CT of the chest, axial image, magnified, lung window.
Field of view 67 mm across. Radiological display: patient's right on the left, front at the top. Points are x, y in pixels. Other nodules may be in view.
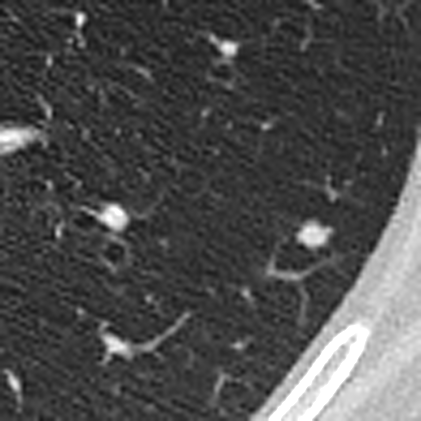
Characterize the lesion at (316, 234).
Solid nodule in the lung, subpleural, about 0.6 x 0.5 cm.